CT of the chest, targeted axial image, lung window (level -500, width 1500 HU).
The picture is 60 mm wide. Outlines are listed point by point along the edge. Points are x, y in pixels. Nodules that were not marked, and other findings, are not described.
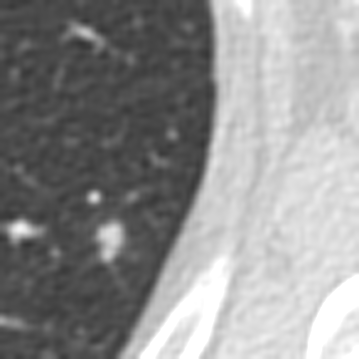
FINDINGS: Solid nodule in the lung, close to the pleura, about 7 mm. Outline: 118,226 99,233 105,264 117,263 127,251 127,235.